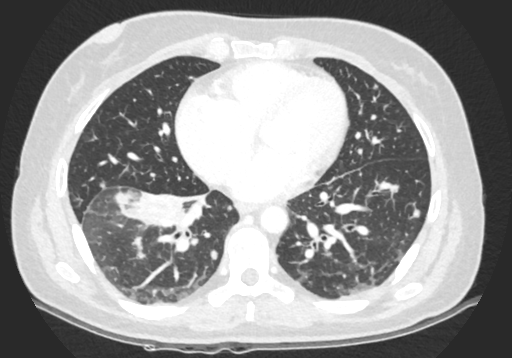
CT of the lungs, contrast-enhanced, axial slice at the level of the lower lung zones, lung window settings.
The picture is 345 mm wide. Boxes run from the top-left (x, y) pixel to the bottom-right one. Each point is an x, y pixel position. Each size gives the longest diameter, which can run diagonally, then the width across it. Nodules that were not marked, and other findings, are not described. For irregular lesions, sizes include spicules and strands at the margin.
- Findings: At least ten lesions are seen on this slice. (1) Nodule, 6 x 4 mm, in the right lower zone, posterior, away from the chest wall, within (137, 252) to (145, 258). (2) Irregular mass or group of merging nodules, 58 x 30 mm, in the right lower zone, within (116, 190) to (202, 232). (3) 6 x 4 mm nodule in the lower zone of the right lung, posteriorly, away from the chest wall, within (192, 239) to (200, 245). (4) Nodule, 7 x 5 mm, in the right lower zone, posterior, within (211, 249) to (217, 259). (5) 3 mm nodule in the right lower zone, at (229, 208). (6) 3 mm nodule in the lower zone of the left lung, at (351, 152). (7) Nodule, 4 mm, in the left lower lung, surrounded by aerated lung, at (360, 151). (8) 3 mm nodule in the left lower zone, away from the chest wall, at (361, 174). (9) 4 mm nodule in the left lower lung, anterior, in contact with the chest wall pleura, at (377, 86). (10) Nodule, 5 mm, in the lower zone of the left lung, at (417, 214).
- Impression: Multiple pulmonary lesions in both lungs, up to 58 mm here.